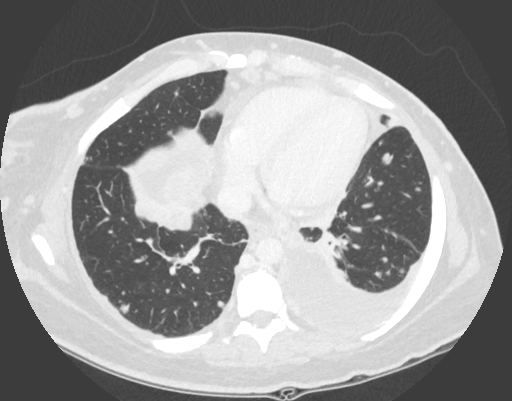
CT of the chest with intravenous contrast, axial image, lung window (level -600, width 1600 HU).
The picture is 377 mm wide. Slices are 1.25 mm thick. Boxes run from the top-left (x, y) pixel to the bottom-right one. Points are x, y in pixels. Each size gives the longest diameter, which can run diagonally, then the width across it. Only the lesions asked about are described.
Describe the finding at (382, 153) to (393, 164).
Nodule in the left lower zone, anteriorly, about 0.9 x 0.8 cm.
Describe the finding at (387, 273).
Nodule in the left lower zone, posterior, close to the pleura, about 0.5 x 0.5 cm. It lies about 8 mm from the chest wall pleura.
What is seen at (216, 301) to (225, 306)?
Nodule in the right lower lung, posteriorly, about 0.7 x 0.4 cm.